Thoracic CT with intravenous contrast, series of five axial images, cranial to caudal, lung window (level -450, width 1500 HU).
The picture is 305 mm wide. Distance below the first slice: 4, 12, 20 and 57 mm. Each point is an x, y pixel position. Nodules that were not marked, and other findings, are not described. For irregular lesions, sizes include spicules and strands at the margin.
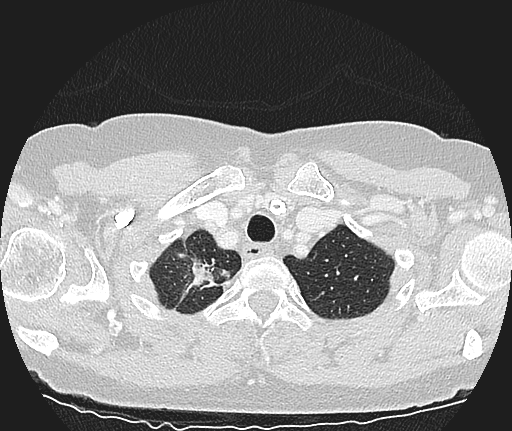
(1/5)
This slice shows a solid lung nodule of about 1.5 x 1.1 cm in the upper zone of the right lung. Position: (201, 276).
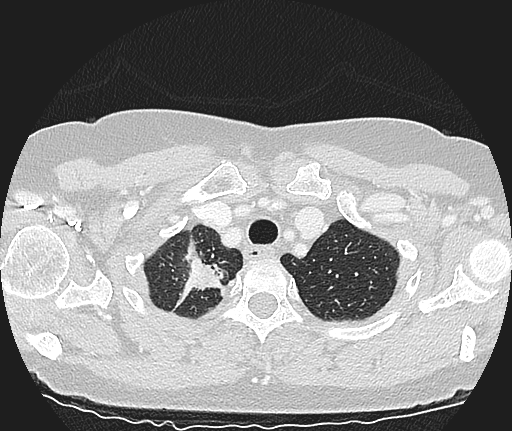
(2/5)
At this level it is about 4.2 x 2.6 cm. It is of uniform soft-tissue density and hides the vessels within it. It lies at (202, 276).
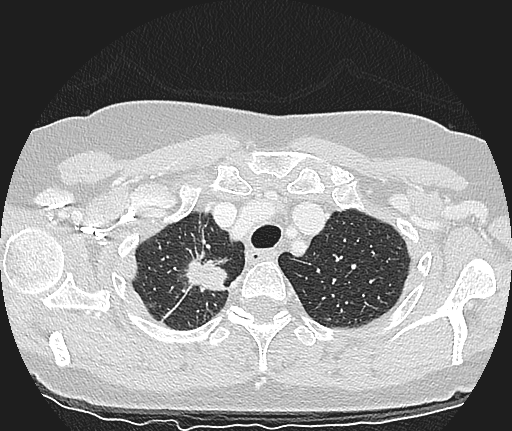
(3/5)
About 2.6 x 1.9 cm here. Location on the image: (209, 276).
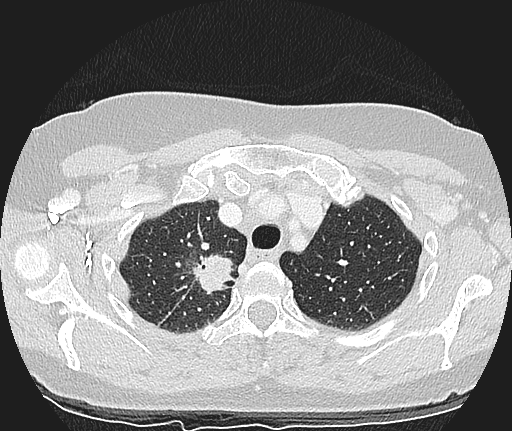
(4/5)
At this level it is about 2.4 x 2.3 cm. Location on the image: (214, 272).
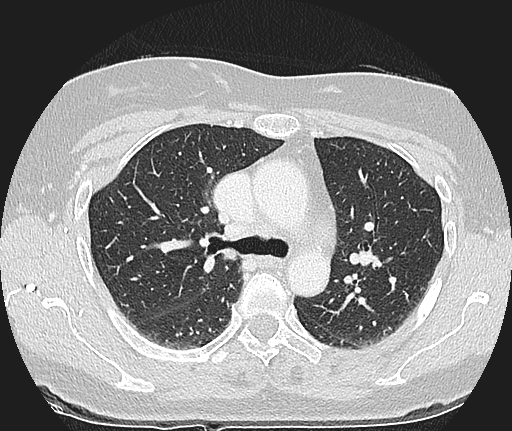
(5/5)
No marked nodule on this slice.
Impression: Solid lung nodule in the upper zone of the right lung, up to 4.2 cm on these images.